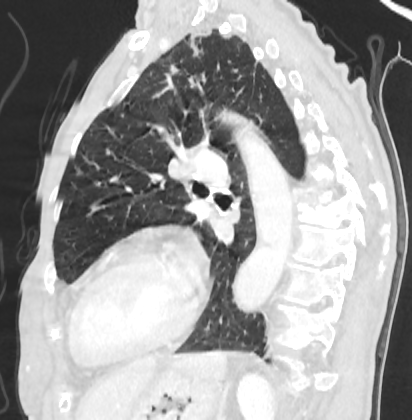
Chest CT with intravenous contrast, sagittal reformat, lung window (level -500, width 1500 HU).
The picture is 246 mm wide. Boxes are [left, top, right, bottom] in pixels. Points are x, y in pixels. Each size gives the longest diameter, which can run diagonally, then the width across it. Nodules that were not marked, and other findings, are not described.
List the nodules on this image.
Two nodules are seen on this plane. (1) 7 mm subsolid nodule in the upper lobe, within [193, 46, 203, 55]. (2) Nodule, 3 mm, in the upper lobe, at (235, 70).